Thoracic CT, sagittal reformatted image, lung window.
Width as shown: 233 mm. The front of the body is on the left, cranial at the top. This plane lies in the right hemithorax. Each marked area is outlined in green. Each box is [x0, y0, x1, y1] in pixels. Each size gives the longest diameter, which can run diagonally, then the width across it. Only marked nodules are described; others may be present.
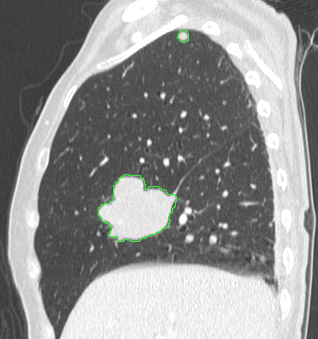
Two lesions are seen on this plane. (1) Solid mass, 57 by 49 mm, in the right lung, within [99, 175, 175, 240]. (2) 8 mm solid nodule in the apical zone of the right lung, within [178, 31, 187, 41].